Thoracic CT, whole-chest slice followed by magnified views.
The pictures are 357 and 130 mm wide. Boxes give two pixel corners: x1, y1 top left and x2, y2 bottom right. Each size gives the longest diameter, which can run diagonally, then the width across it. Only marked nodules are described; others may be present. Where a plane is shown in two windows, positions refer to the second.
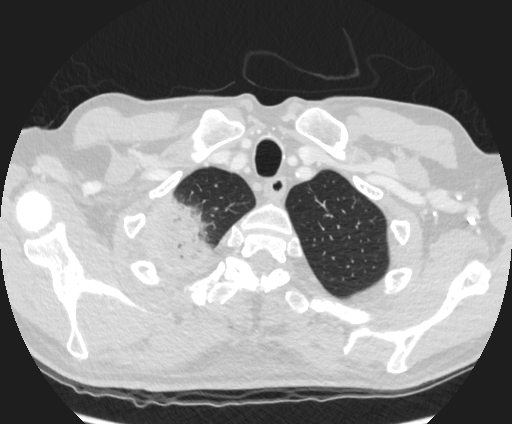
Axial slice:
This slice shows a solid lung mass of about 61 x 44 mm in the right apical zone, posteriorly. Position: x1=143 y1=193 x2=216 y2=274.
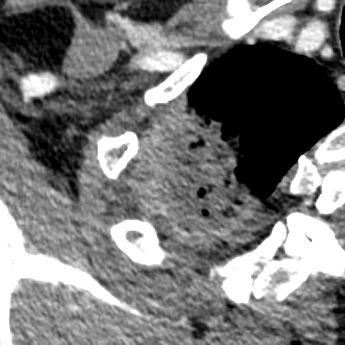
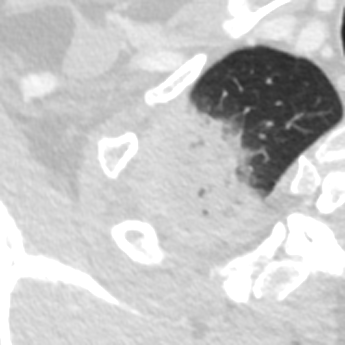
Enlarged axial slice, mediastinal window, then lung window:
This slice shows a solid lung mass of about 61 x 44 mm in the right apical lung. It is of uniform soft-tissue density and hides the vessels within it. On the soft-tissue window it remains visible, about 30 HU. It lies within x1=134 y1=95 x2=270 y2=246.
Conclusion: Solid lung mass in the apical zone of the right lung, up to 61 mm on these images.